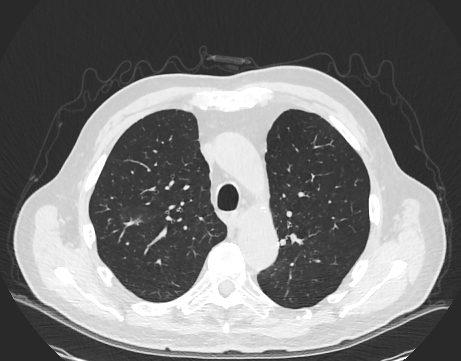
CT of the lungs without contrast, axial image, lung window.
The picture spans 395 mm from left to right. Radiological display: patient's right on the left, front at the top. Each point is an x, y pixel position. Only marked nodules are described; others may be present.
Description: There is a solid nodule in the right upper zone, measuring about 5 mm. It is larger on the slices above. Position: (137, 221).